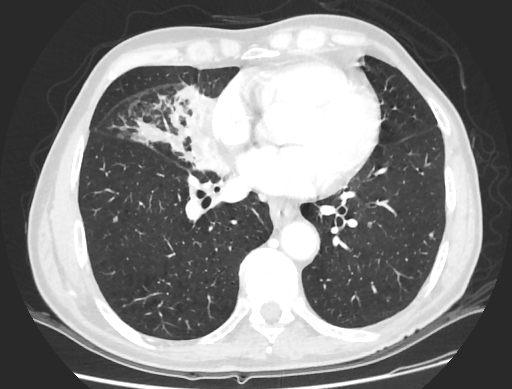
Thoracic CT, axial image, lung window (level -550, width 1400 HU).
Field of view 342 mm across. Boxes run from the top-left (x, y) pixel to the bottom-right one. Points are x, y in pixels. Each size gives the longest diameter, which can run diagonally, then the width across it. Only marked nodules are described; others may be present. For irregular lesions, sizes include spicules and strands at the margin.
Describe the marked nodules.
At least two lesions are seen on this slice. (1) 6 by 4 mm nodule in the right lung, surrounded by aerated lung, at (116, 219). (2) Irregular mass or group of merging nodules, 71 by 51 mm, in the right lung, anteriorly, within (138, 86) to (231, 178).